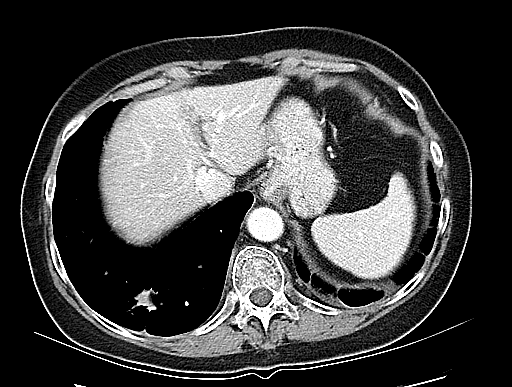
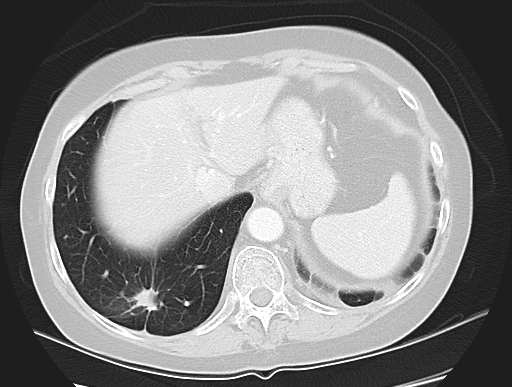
CT of the lungs, axial image, shown in a soft-tissue window and a lung window.
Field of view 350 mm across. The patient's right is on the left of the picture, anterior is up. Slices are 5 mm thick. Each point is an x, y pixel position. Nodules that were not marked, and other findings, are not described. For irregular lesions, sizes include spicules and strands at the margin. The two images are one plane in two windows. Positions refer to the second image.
- Findings: Solid pulmonary nodule in the right lower lobe, posteriorly, about 18 by 15 mm.
- Appearance: It is of soft-tissue attenuation, about 90 HU.
- Position: It lies at (146, 298).
- Impression: 18 mm solid pulmonary nodule in the right lower lobe.